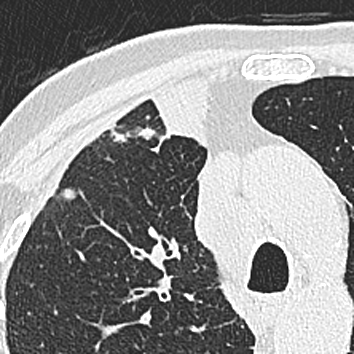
CT of the chest, six magnified axial slices from top to bottom, lung window (level -550, width 1400 HU).
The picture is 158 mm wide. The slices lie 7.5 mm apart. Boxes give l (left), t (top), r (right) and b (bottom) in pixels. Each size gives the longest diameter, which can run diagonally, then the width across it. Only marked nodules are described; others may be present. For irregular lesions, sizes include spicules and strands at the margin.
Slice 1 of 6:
Solid mass in the lung, about 3.3 x 3.0 cm. Position: l=153, t=80, r=211, b=147.
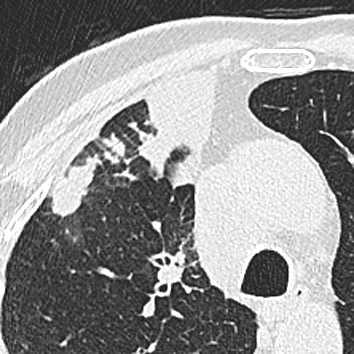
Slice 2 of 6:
About 5.7 x 3.7 cm here. Location on the image: l=129, t=69, r=216, b=189.
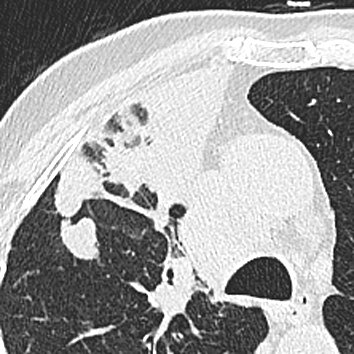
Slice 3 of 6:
About 11.1 x 5.9 cm here. It lies within l=56, t=64, r=233, b=259.
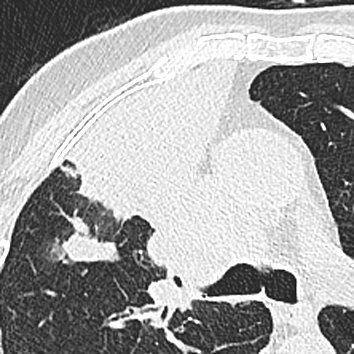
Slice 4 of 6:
The mass measures about 9.6 x 6.1 cm here. Its bounding box is l=65, t=61, r=235, b=262.
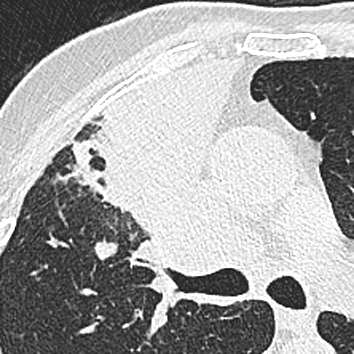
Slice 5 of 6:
It measures about 10.2 x 7.5 cm on this slice. Position: l=73, t=59, r=241, b=275.
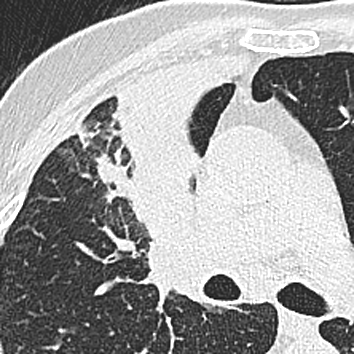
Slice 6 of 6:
It measures about 9.4 x 6.0 cm on this slice. Its bounding box is l=99, t=54, r=249, b=246.
Impression: Solid mass in the lung, up to 11.1 cm on these images.